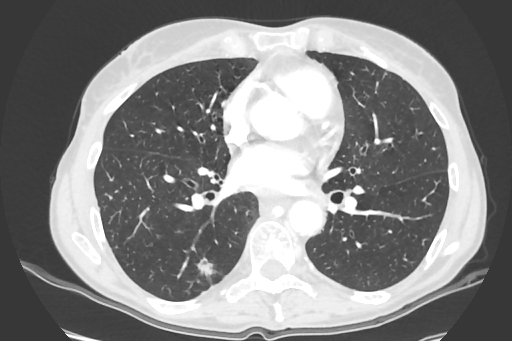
CT of the chest, contrast-enhanced, whole-chest slice followed by magnified views.
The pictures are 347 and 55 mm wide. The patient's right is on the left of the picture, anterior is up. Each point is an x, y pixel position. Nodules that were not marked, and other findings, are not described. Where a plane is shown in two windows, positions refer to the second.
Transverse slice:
A solid nodule is seen in the right lung, posteriorly; it measures about 12 x 9 mm on this slice. Position: (205, 266).
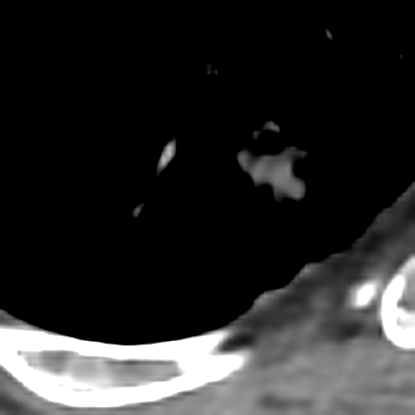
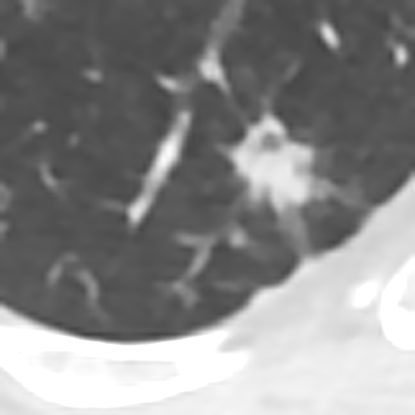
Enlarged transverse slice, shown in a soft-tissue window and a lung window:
There is a solid nodule in the right lung, measuring about 12 x 9 mm.
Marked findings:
Solid nodule in the right lung, up to 12 mm on these images.